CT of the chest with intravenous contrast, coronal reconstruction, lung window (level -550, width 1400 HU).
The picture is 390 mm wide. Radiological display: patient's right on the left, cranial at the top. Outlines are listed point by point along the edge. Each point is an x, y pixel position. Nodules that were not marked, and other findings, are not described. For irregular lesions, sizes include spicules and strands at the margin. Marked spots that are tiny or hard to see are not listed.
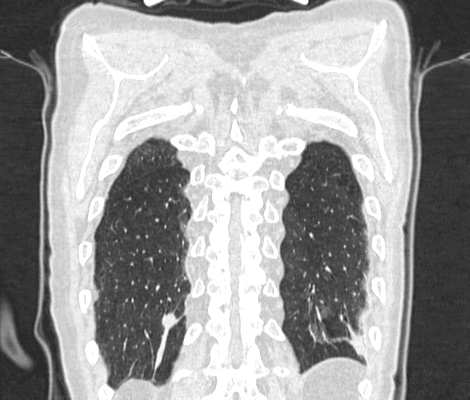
{"findings": "Irregular nodule or cluster of touching nodules in the left basal lung, about 29 x 12 mm.", "appearance": "It is of uniform soft-tissue density and hides the vessels within it.", "position": "(352, 331) (350, 340) (351, 345) (355, 348) (355, 351) (366, 359) (367, 362) (367, 350) (364, 347) (363, 338) (360, 332) (359, 335) (356, 335)."}